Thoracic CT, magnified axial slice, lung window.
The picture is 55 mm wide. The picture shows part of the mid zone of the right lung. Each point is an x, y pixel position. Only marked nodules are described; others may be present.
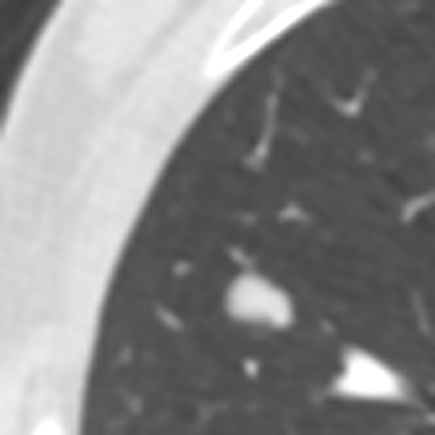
This slice shows a solid pulmonary nodule of about 0.9 x 0.7 cm in the right mid zone. Position: (254, 299).